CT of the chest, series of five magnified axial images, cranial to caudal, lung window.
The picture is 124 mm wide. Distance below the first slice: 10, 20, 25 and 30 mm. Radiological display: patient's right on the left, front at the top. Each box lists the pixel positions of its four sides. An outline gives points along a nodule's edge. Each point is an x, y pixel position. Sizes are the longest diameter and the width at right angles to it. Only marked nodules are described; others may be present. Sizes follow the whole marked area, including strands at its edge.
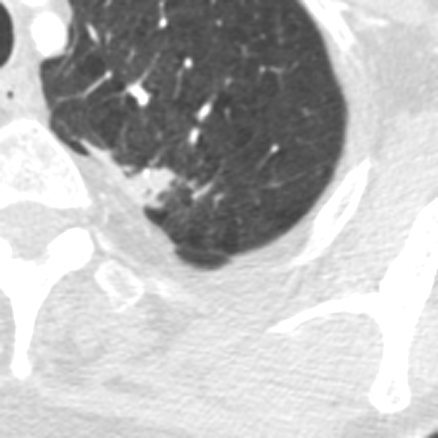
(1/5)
There is a solid mass in the lung, measuring about 2.2 x 1.2 cm. It is larger on the slices below. Its outline runs through (100, 156) (100, 161) (118, 187) (137, 206) (144, 205) (143, 196) (147, 191) (153, 198) (163, 193) (172, 182) (171, 173) (153, 173) (127, 181) (109, 158).
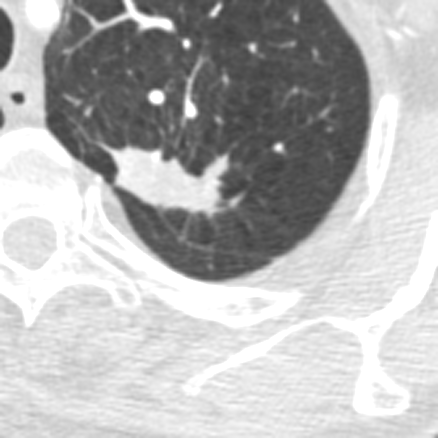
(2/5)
At this level it is about 3.2 x 2.1 cm. Its bounding box is left=113, top=149, right=225, bottom=210.
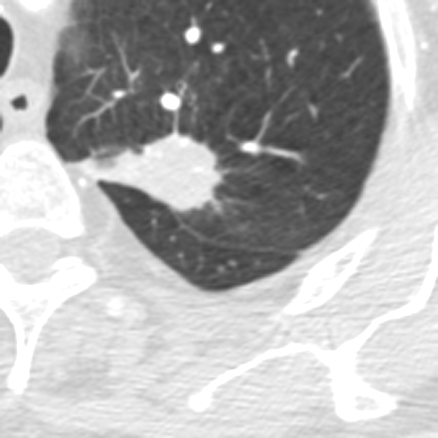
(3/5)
At this level it is about 3.9 x 2.1 cm. Position: left=81, top=136, right=217, bottom=209.
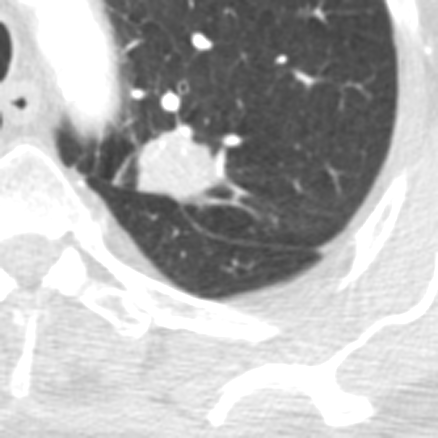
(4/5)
The mass measures about 2.5 x 2.0 cm here. Its bounding box is left=139, top=126, right=222, bottom=196.
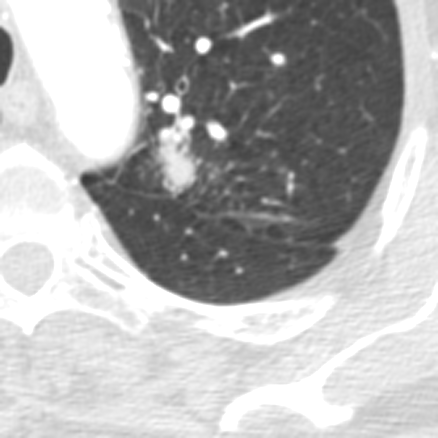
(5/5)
At this level it is about 1.2 x 0.7 cm. This slice passes near its lower edge. It lies within left=163, top=144, right=193, bottom=185.
IMPRESSION: Solid mass in the lung. It is 3.9 x 2.1 cm at its widest and spans 35 mm craniocaudally.